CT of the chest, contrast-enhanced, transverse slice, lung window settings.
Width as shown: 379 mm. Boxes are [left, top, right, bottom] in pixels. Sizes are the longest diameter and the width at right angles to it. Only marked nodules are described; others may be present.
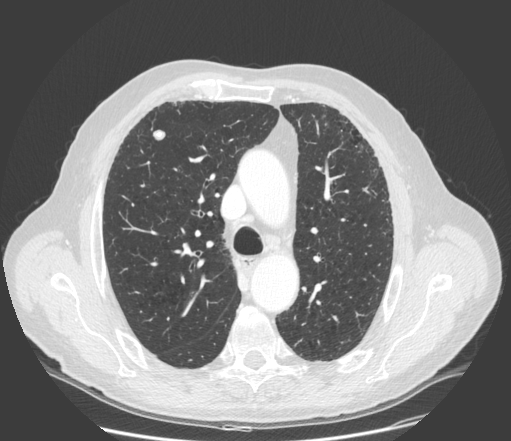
On this image: This slice shows a rounded nodule of about 9 mm in the right upper lobe, anteriorly. Location on the image: [154, 130, 165, 141].